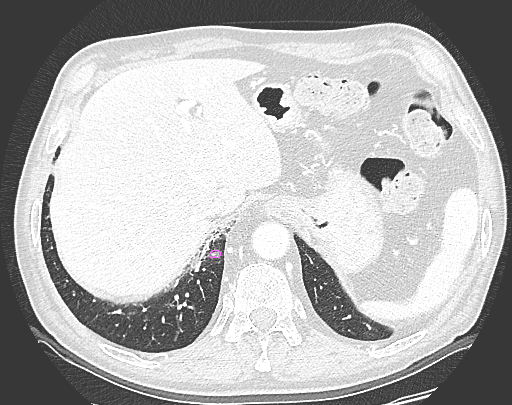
CT of the chest, transverse slice, lung window (level -600, width 1500 HU).
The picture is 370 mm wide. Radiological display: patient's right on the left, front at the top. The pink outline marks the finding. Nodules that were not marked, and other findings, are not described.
- Findings: This slice shows a nodule of about 7 x 4 mm in the right basal lung.
- Impression: Nodule in the basal zone of the right lung, 6 mm in average diameter.